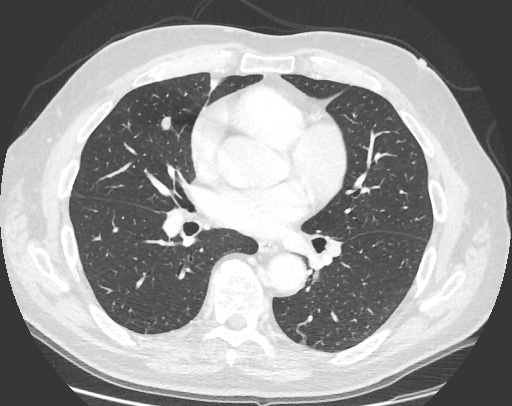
Thoracic CT with intravenous contrast, axial slice, lung window.
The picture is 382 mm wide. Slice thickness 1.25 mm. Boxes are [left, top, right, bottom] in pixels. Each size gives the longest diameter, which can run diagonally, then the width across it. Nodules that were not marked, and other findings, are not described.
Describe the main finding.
Oval solid nodule in the mid zone of the right lung, anteriorly, away from the chest wall, about 11 by 8 mm.
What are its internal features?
It is of uniform soft-tissue density and hides the vessels within it.
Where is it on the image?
Its bounding box is [161, 117, 170, 131].